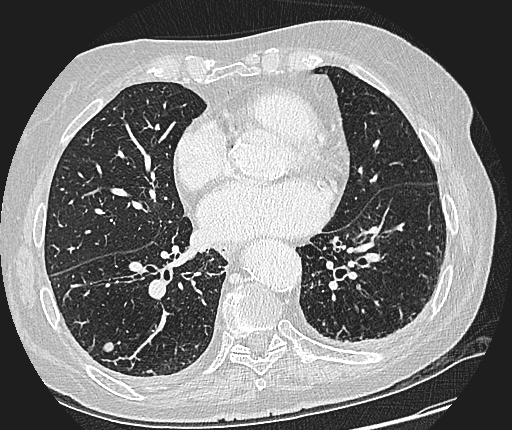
CT of the lungs, contrast-enhanced, axial slice, lung window settings.
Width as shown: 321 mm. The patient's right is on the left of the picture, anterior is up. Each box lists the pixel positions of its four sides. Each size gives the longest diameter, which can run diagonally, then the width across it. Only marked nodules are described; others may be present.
This slice shows a solid nodule of about 8 mm in the right lung, posterior. Location on the image: left=102, top=342, right=114, bottom=352.